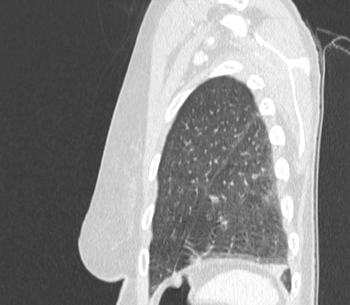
CT of the lungs, sagittal reformat, lung window.
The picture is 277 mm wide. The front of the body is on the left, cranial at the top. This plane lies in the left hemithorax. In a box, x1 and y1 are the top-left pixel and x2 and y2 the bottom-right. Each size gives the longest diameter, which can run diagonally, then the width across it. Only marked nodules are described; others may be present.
Findings: Nodule in the lower zone of the left lung, about 0.7 x 0.5 cm. Location on the image: x1=210 y1=196 x2=218 y2=201.
Conclusion: 0.7 cm nodule in the left lower lung.